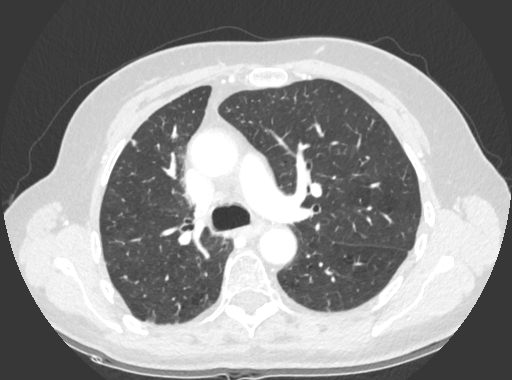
Chest CT, contrast-enhanced, series of five axial images, cranial to caudal, lung window (level -600, width 1500 HU).
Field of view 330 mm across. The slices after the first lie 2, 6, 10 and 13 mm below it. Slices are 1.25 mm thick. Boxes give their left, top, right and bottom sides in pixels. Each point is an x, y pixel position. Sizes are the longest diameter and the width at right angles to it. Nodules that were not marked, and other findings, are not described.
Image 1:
Two nodules are seen on this slice. (1) Nodule, 3 mm, in the right upper zone, posterior, subpleural, at (125, 277). (2) Nodule, 4 mm, in the right upper lung, anterior, at (134, 141).
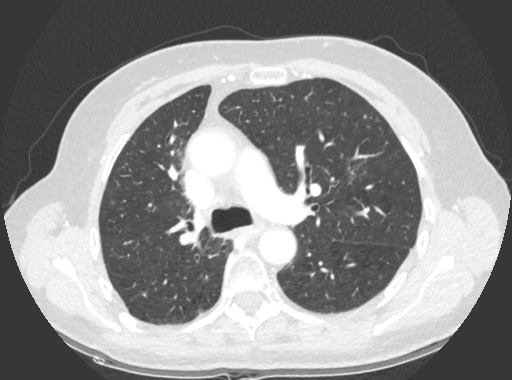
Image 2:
This slice shows a nodule of about 4 mm in the left lung, anteriorly. Position: (365, 115).
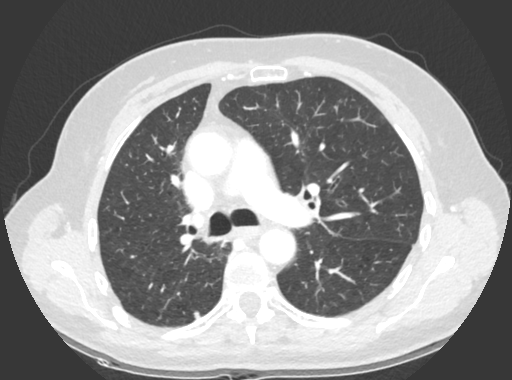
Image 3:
There is a nodule in the right lung, posteriorly, measuring about 6 mm. Location on the image: left=193, top=311, right=200, bottom=319.
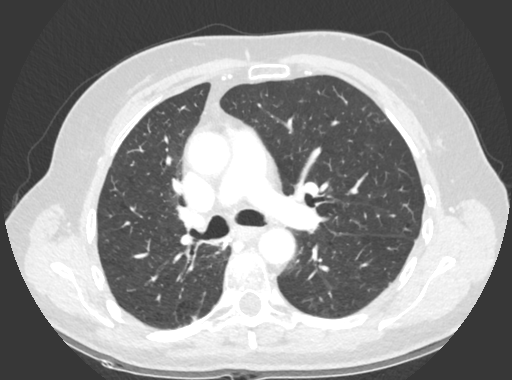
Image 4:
There is a nodule in the right lung, posteriorly, measuring about 4 mm. Location on the image: (194, 317).
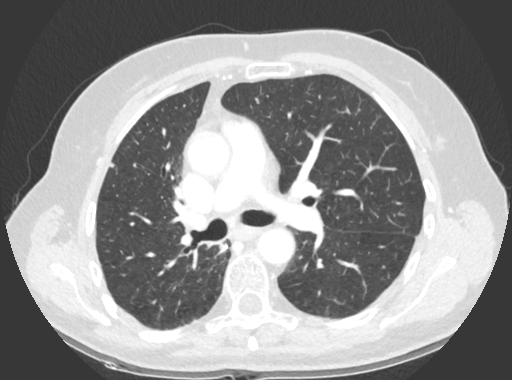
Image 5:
This slice shows a nodule of about 5 mm in the right mid lung, against the costal pleura. It lies within left=109, top=163, right=115, bottom=168.
Impression: These slices show multiple nodules in both lungs.